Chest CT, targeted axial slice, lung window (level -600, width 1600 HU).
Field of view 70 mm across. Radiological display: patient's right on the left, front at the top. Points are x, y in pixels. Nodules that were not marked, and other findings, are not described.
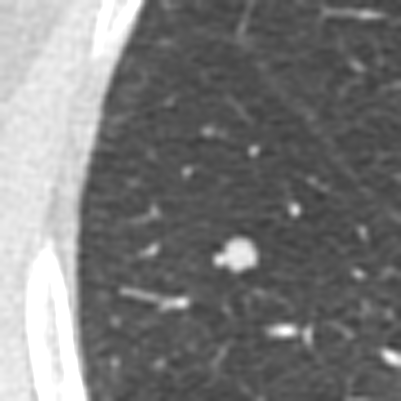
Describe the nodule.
A nodule is seen in the lung, surrounded by aerated lung; it measures about 5 mm on this slice.
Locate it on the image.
Position: (238, 256).